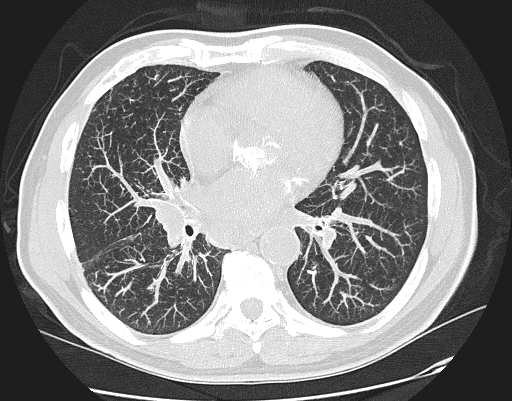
Chest CT without contrast, axial maximum intensity projection, 9 mm slab, lung window settings.
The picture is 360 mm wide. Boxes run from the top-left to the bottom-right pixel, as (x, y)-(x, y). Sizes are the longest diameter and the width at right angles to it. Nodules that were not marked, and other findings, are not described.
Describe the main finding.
This projection shows a solid mass of about 3.1 x 2.2 cm in the right mid zone.
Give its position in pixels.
Position: (156, 202)-(189, 244).